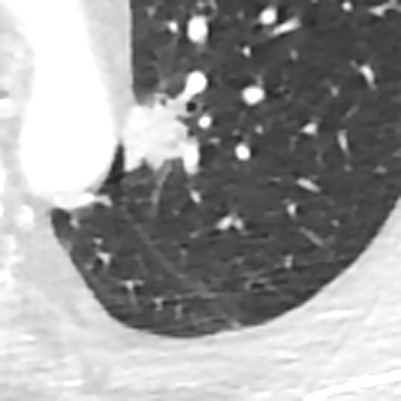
CT of the lungs, series of six enlarged axial images, cranial to caudal, lung window.
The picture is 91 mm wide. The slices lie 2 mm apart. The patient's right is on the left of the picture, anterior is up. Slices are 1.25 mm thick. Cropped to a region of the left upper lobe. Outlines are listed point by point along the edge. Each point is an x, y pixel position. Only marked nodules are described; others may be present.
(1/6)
This slice shows a solid lung nodule of about 20 by 15 mm in the left upper lobe, against the mediastinum or hilum. It is of uniform soft-tissue density and hides the vessels within it. Outline: 188,100 178,100 158,112 136,113 124,127 130,167 140,159 157,165 170,156 186,154 189,137 180,119 189,112.
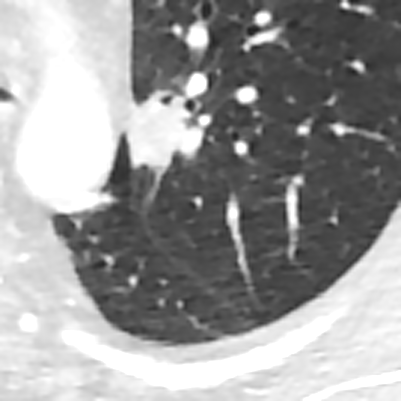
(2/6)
There is a solid lung nodule in the left upper lobe, against the mediastinum or hilum, measuring about 19 by 14 mm. Outline: 157,94 136,109 130,124 130,143 136,167 149,165 160,171 172,152 182,147 184,122 191,118 183,112 182,100 163,109.
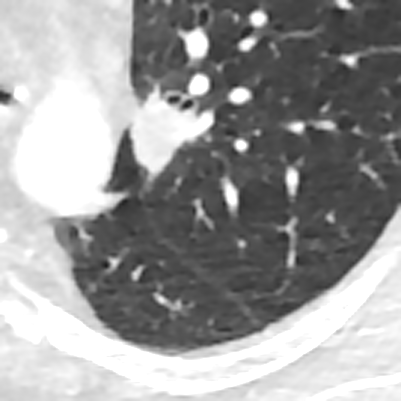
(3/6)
A solid lung nodule is seen in the left upper lobe, against the mediastinum or hilum; it measures about 19 by 15 mm on this slice. Its edge follows 158,95 139,112 130,130 130,146 139,167 149,177 159,176 168,161 188,144 195,124 191,115 175,114.
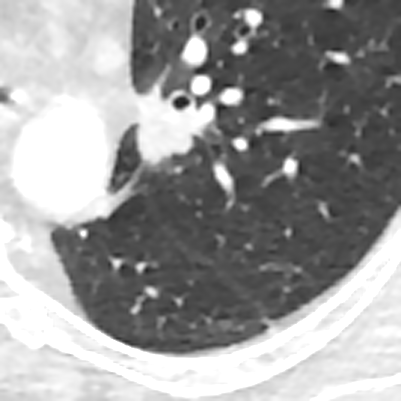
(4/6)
This slice shows a solid lung nodule of about 18 by 16 mm in the left upper lobe, abutting the mediastinal or hilar structures. Its edge follows 155,89 139,103 142,158 150,165 183,155 192,137 207,127 194,109 172,111.
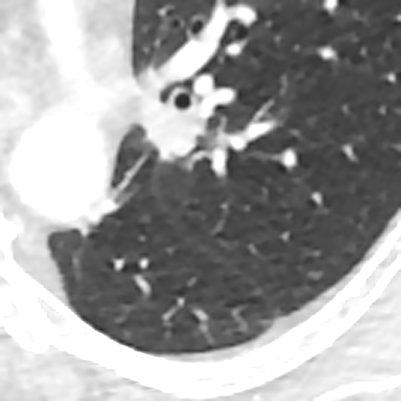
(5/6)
There is a solid lung nodule in the left upper lobe, measuring about 19 by 12 mm. Its edge follows 145,82 139,116 151,143 166,158 175,159 200,138 201,125 197,118 166,105 153,86.
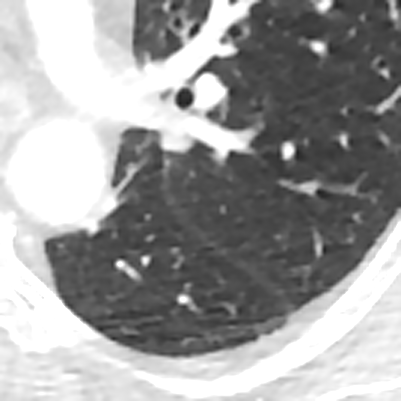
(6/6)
Solid lung nodule in the left upper lobe, about 9 by 6 mm. Its edge follows 170,115 166,119 166,146 184,150 191,139 183,119.
Summary: Solid lung nodule in the left upper lobe, up to 20 mm on these images.